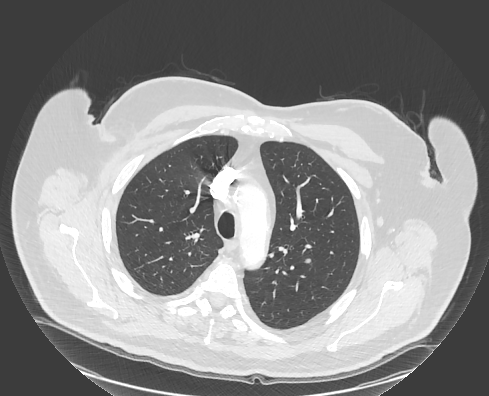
Thoracic CT, axial image, lung window (level -600, width 1600 HU).
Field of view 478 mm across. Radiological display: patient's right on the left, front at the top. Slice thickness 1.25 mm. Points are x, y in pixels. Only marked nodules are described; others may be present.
{"findings": "There is a solid nodule in the left upper lobe, measuring about 0.7 x 0.5 cm.", "position": "(308, 261)."}